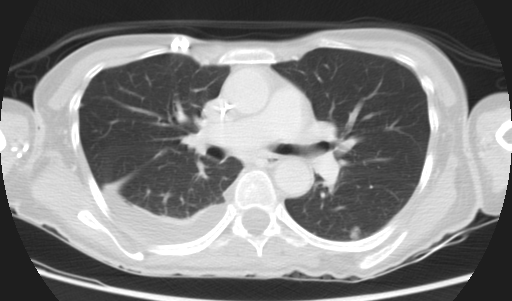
Thoracic CT with intravenous contrast, transverse slice, lung window.
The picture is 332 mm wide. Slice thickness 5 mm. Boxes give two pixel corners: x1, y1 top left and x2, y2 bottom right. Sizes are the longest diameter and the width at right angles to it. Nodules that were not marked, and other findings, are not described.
Findings: This slice shows a solid nodule of about 0.9 x 0.7 cm in the left lung, posteriorly, abutting the pleura. It lies within x1=350 y1=227 x2=360 y2=239.